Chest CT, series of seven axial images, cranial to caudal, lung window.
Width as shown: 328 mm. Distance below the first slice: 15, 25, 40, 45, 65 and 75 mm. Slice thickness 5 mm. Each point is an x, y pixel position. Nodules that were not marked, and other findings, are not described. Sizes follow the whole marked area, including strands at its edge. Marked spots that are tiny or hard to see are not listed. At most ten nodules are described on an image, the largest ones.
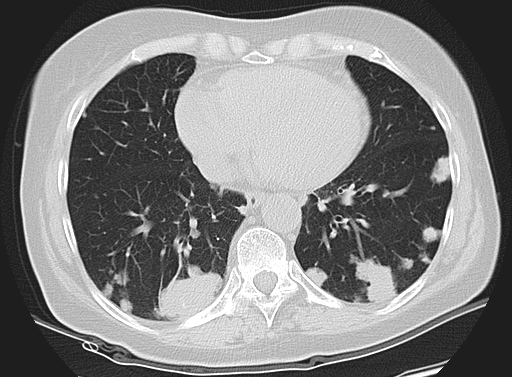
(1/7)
This slice shows at least seven lesions. (1) 4 mm nodule in the right lower zone, anteriorly, abutting the pleura, at (84, 115). (2) Cluster of touching nodules or irregular nodule, 22 by 16 mm, in the right lower lobe, posteriorly, at (123, 277). (3) 44 by 30 mm solid lung mass in the right lower lobe, posterior, at (186, 296). (4) Nodule, 14 by 12 mm, in the left lower lung, posterior, at (316, 274). (5) Group of merging nodules or irregular mass, 40 by 26 mm, in the left lower lobe, posteriorly, at (382, 287). (6) Solid nodule, 13 by 11 mm, in the left lower lobe, posterior, at (431, 234). (7) Nodule, 19 by 12 mm, in the left lower zone, against the costal pleura, at (441, 174).
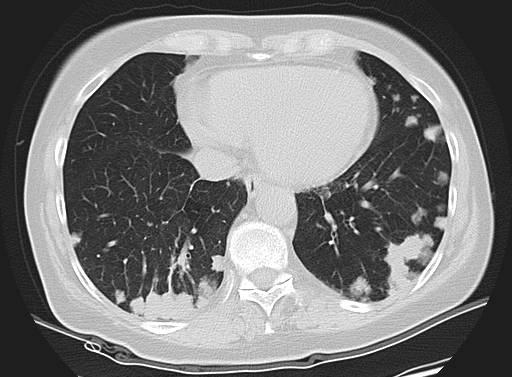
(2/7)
This slice shows at least 12 lesions. (1) Nodule, 11 by 7 mm, in the right lower zone, peripheral, at (76, 238). (2) Solid lung mass, 42 by 19 mm, in the right lower lobe, posteriorly, at (157, 306). (3) 19 by 12 mm solid nodule in the right lower lobe, posterior, at (206, 291). (4) Cluster of touching nodules or irregular nodule, 18 by 16 mm, in the left lower lobe, posteriorly, against the costal pleura, at (362, 285). (5) 46 by 28 mm solid lung mass in the left lower lobe, posteriorly, in contact with the chest wall pleura, at (414, 248). (6) 13 by 8 mm solid nodule in the lower zone of the left lung, at (412, 120). (7) 12 by 9 mm nodule in the left lower lung, at (417, 217). (8) 13 by 10 mm solid nodule in the left lower zone, at (432, 136). (9) Nodule, 8 mm, in the left lower lung, against the costal pleura, at (440, 208). (10) 9 mm nodule in the left lower zone, at (443, 179).
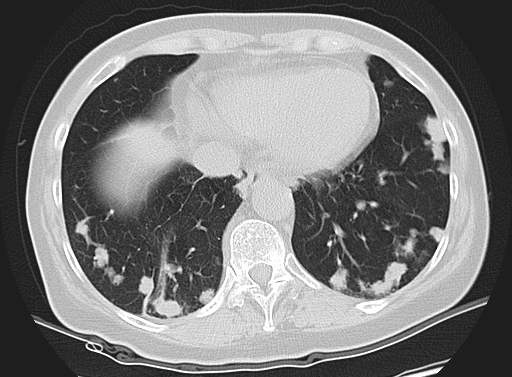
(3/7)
At least 11 lesions are seen on this slice. (1) Nodule, 10 by 8 mm, in the right lower zone, subpleural, at (81, 229). (2) 14 by 10 mm irregular nodule or cluster of touching nodules in the right lower zone, posterior, close to the pleura, at (101, 256). (3) Solid nodule, 18 by 11 mm, in the right lower lobe, posteriorly, at (169, 308). (4) Nodule, 11 by 7 mm, in the right lower lung, posteriorly, surrounded by aerated lung, at (170, 268). (5) 12 by 8 mm nodule in the lower zone of the right lung, posterior, at (207, 296). (6) 15 by 13 mm nodule in the left lower zone, posteriorly, at (338, 281). (7) Nodule, 8 mm, in the left lower zone, surrounded by aerated lung, at (362, 204). (8) Group of merging nodules or irregular mass, 35 by 18 mm, in the left lower lobe, posteriorly, at (394, 272). (9) 20 by 11 mm solid nodule in the left lower lobe, posterior, at (408, 249). (10) 41 by 16 mm group of merging nodules or irregular mass in the left lower lung, at (432, 126).
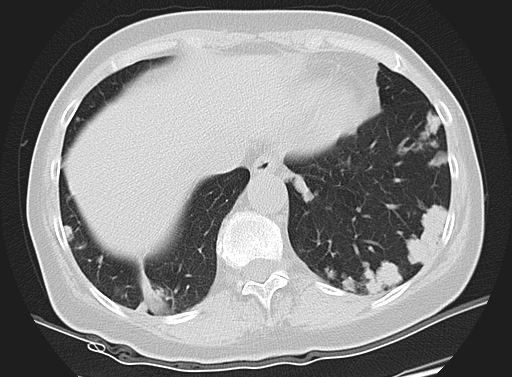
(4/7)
This slice shows at least seven lesions. (1) Nodule, 12 by 4 mm, in the right lower lung, at (68, 229). (2) Nodule, 4 mm, in the lower zone of the right lung, anterior, subpleural, at (78, 119). (3) Nodule, 10 by 7 mm, in the lower zone of the left lung, posterior, at (332, 274). (4) 29 by 25 mm irregular nodule or cluster of touching nodules in the left lower lobe, posteriorly, against the costal pleura, at (387, 275). (5) Solid lung mass, 42 by 19 mm, in the left lower lobe, posteriorly, in contact with the chest wall pleura, at (434, 222). (6) Irregular nodule or cluster of touching nodules, 21 by 11 mm, in the left lower lung, at (433, 121). (7) 13 by 9 mm solid nodule in the left lower lung, at (441, 159).
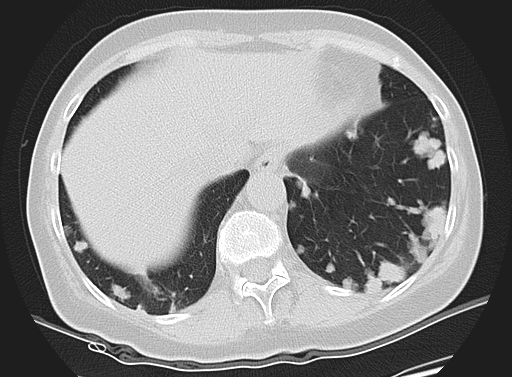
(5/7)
At least ten lesions are seen on this slice. (1) Nodule, 8 mm, in the right lower zone, at (68, 231). (2) 10 by 8 mm nodule in the right lower zone, posterior, at (79, 246). (3) Nodule, 14 by 8 mm, in the right lower zone, posterior, in contact with the chest wall pleura, at (121, 292). (4) 6 mm nodule in the lower zone of the left lung, at (292, 204). (5) Nodule, 6 mm, in the lower zone of the left lung, posterior, at (300, 249). (6) Nodule, 7 mm, in the left lower zone, posteriorly, at (331, 268). (7) Nodule, 9 mm, in the left lower lung, anteriorly, at (352, 134). (8) 31 by 20 mm solid lung mass in the left lower lobe, posterior, in contact with the chest wall pleura, at (390, 273). (9) 46 by 25 mm irregular mass or group of merging nodules in the left lower lobe, posterior, in contact with the chest wall pleura, at (432, 221). (10) Solid nodule, 27 by 20 mm, in the left lower zone, at (428, 148).
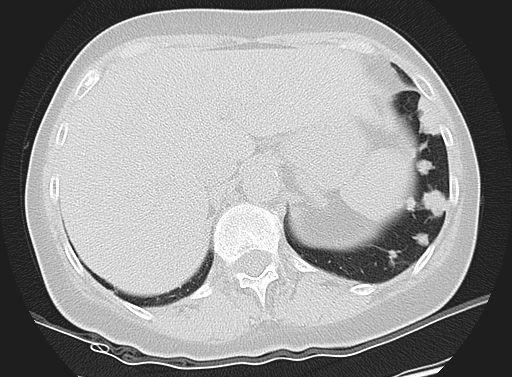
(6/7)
This slice shows at least three nodules. (1) Nodule, 12 by 10 mm, in the left lower zone, at (424, 166). (2) Solid nodule, 28 by 12 mm, in the lower zone of the left lung, anteriorly, against the costal pleura, at (428, 124). (3) 19 by 16 mm solid nodule in the left lower lobe, posterior, at (433, 200).
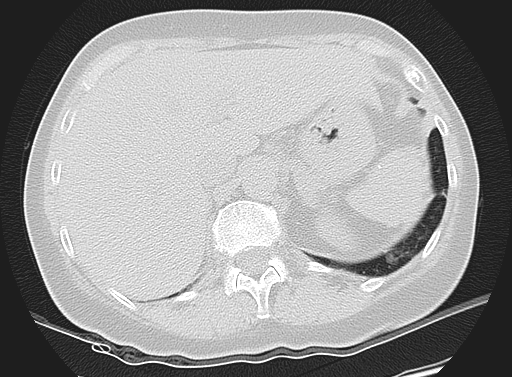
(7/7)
There is a cluster of touching nodules or irregular nodule in the lower zone of the left lung, anteriorly, measuring about 23 by 10 mm. Position: (427, 119).
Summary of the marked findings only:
These slices show multiple lesions in both lungs.